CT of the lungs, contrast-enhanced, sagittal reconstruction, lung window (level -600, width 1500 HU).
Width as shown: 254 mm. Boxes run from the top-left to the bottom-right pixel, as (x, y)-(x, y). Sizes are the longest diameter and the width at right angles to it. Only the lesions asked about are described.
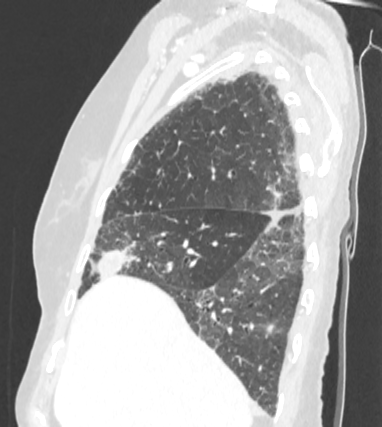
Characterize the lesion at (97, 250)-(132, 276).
Solid nodule in the lower zone, anteriorly, about 2.6 x 1.7 cm.